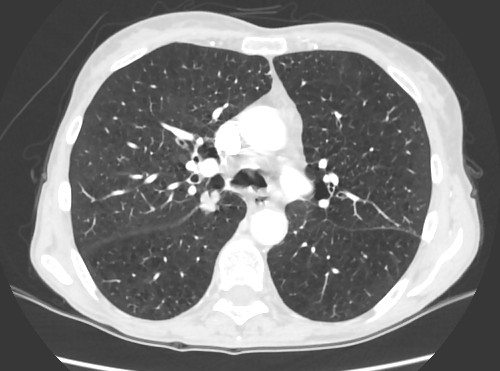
CT of the chest, axial slice, lung window settings.
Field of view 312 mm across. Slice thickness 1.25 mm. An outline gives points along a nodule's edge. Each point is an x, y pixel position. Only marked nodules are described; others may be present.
{"findings": "A solid pulmonary nodule is seen in the right lung; it measures about 1.5 x 1.3 cm on this slice.", "position": "Its edge follows 205,191 200,199 200,208 205,212 212,213 215,211 215,204 219,200 219,194 217,192 213,192 210,197 208,195 208,191."}